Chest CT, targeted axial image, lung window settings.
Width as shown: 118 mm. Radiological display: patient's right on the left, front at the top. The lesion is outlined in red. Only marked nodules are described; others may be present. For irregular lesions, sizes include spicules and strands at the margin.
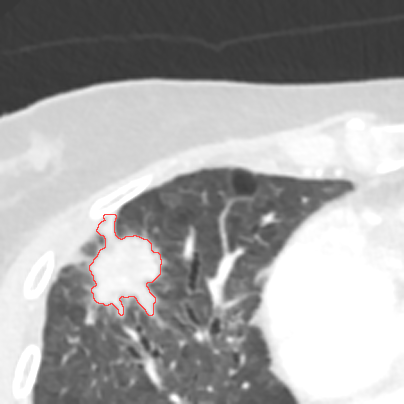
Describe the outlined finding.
An irregular solid nodule is seen in the lung; it measures about 3.2 x 2.2 cm on this slice.
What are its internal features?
It is of uniform soft-tissue density and hides the vessels within it.